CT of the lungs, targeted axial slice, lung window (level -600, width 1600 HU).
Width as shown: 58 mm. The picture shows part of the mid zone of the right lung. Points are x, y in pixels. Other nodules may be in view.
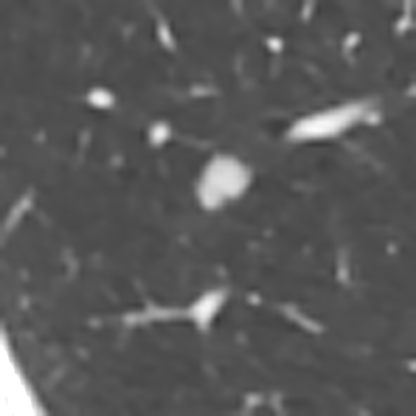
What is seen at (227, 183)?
Solid nodule in the mid zone of the right lung, about 9 x 7 mm.